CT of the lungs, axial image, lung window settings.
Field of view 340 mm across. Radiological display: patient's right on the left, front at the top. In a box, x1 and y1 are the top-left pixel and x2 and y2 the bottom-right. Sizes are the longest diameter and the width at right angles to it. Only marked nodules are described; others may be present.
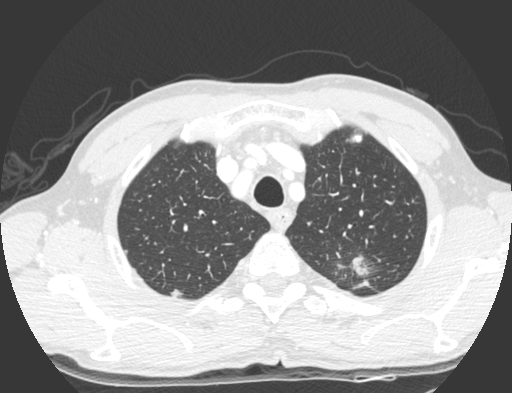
FINDINGS: This slice shows two pulmonary nodules. (1) Pulmonary nodule, 0.6 x 0.4 cm, posterior, abutting the pleura, within x1=173 y1=290 x2=180 y2=295. (2) 1.0 x 0.8 cm solid pulmonary nodule in the upper zone of the left lung, posteriorly, within x1=356 y1=260 x2=366 y2=273.
Conclusion: Multiple pulmonary nodules, up to 1.0 cm here.